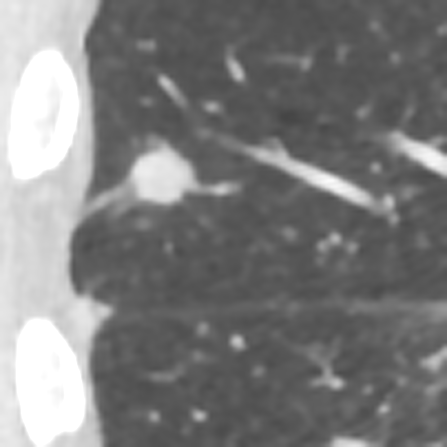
Chest CT, three enlarged axial slices from top to bottom, lung window settings.
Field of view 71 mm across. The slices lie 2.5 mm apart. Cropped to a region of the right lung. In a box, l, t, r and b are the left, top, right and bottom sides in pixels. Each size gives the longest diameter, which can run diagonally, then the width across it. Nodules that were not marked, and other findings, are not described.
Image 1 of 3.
There is a solid nodule in the right lung, peripheral, measuring about 11 by 10 mm. It is of uniform soft-tissue density and hides the vessels within it. It lies within l=133, t=146, r=202, b=207.
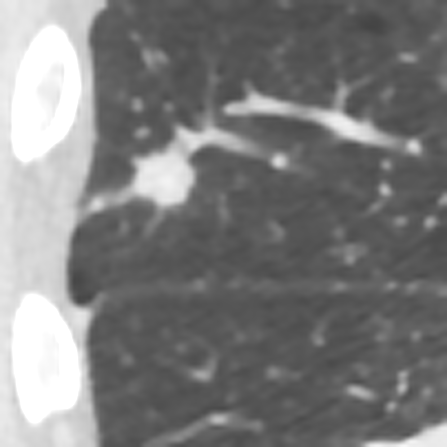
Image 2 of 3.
At this level it is about 10 by 10 mm. Position: l=137, t=146, r=198, b=207.
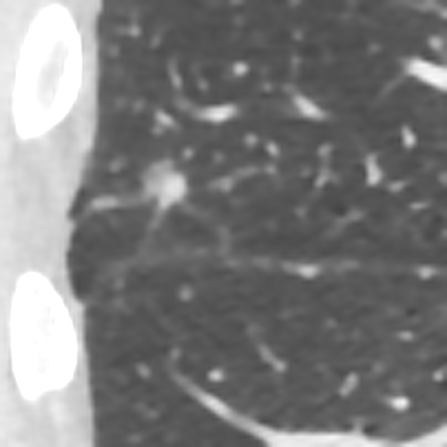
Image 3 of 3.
It measures about 6 mm on this slice. Location on the image: l=151, t=173, r=189, b=203.
Impression: Solid nodule in the right lung, up to 11 mm on these images.